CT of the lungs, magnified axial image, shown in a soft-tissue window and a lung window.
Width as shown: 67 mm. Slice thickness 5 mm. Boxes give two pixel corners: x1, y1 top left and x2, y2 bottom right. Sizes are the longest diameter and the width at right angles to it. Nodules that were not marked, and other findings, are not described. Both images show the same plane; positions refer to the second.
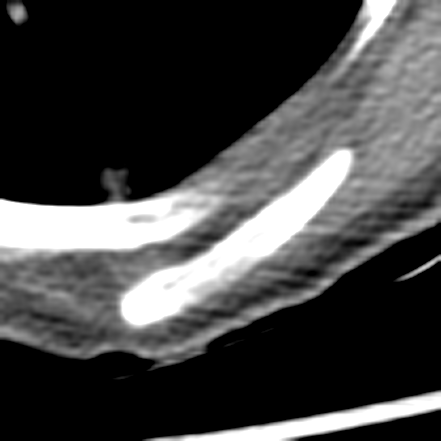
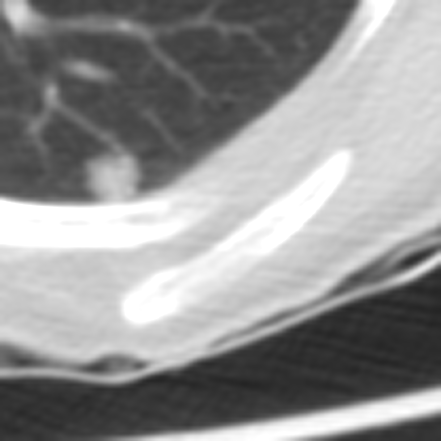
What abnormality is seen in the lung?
There is a solid nodule in the lung, in contact with the chest wall pleura, measuring about 9 mm.
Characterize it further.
It is dense throughout, with no ground-glass part.
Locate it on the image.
Position: x1=89 y1=153 x2=143 y2=207.